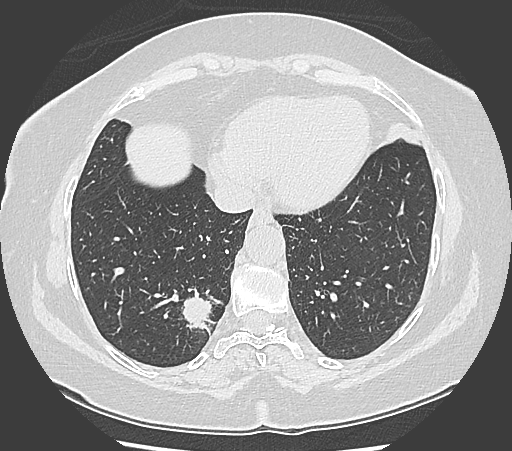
CT of the lungs, axial slice through the lower lungs, lung window (level -600, width 1600 HU).
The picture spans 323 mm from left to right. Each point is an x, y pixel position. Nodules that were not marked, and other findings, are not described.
Solid lung nodule in the right lower lobe, posteriorly, about 21 by 19 mm. Location on the image: (197, 311).